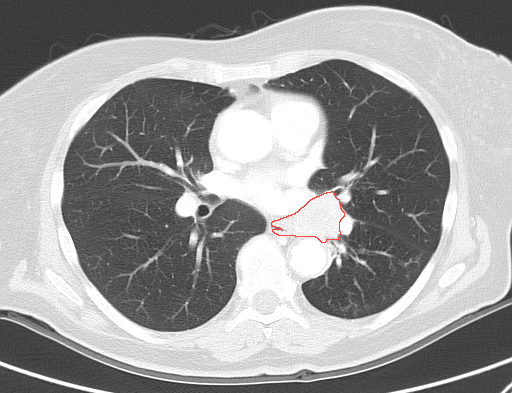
Thoracic CT, contrast-enhanced, axial slice, lung window settings.
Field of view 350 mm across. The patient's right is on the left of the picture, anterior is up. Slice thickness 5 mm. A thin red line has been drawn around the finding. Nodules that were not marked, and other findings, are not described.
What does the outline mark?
There is an irregular solid mass in the left lung, measuring about 5.0 x 3.2 cm.